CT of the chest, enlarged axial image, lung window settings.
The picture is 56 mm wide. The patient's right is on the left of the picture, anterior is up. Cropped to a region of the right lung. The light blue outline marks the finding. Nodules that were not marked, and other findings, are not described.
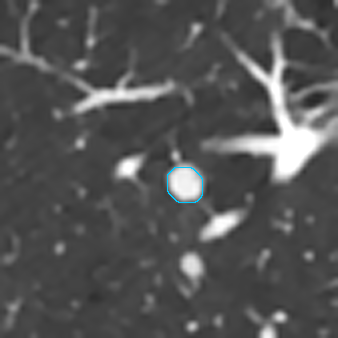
- Findings: This slice shows a solid lung nodule of about 6 mm in the right lung, surrounded by aerated lung.
- Appearance: It is of uniform soft-tissue density and hides the vessels within it.